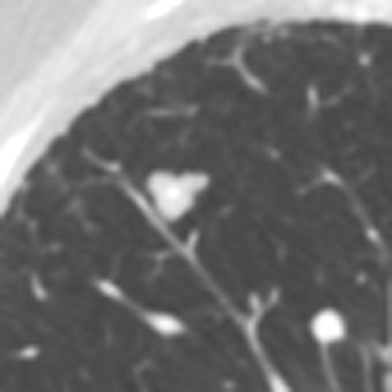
Thoracic CT, targeted axial slice, lung window (level -600, width 1600 HU).
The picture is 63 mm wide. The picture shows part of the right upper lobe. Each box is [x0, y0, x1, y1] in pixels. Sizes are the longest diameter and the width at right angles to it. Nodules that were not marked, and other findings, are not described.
Description: A nodule is seen in the right upper lobe; it measures about 11 by 9 mm on this slice. Location on the image: [148, 171, 211, 225].